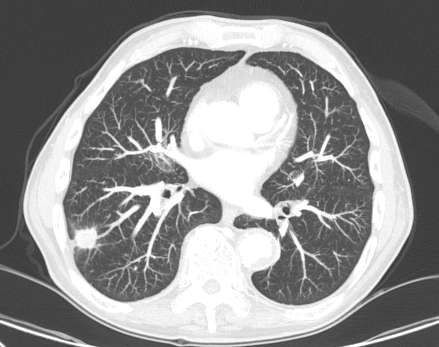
Chest CT with intravenous contrast, axial MIP over 9 mm, lung window settings.
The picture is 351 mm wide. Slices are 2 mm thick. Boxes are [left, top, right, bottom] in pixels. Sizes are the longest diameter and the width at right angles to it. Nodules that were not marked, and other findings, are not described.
- Findings: There is a solid lung nodule in the right lung, posterior, measuring about 29 x 24 mm.
- Position: It lies within [70, 224, 101, 251].
- Impression: 29 mm solid lung nodule in the right lung.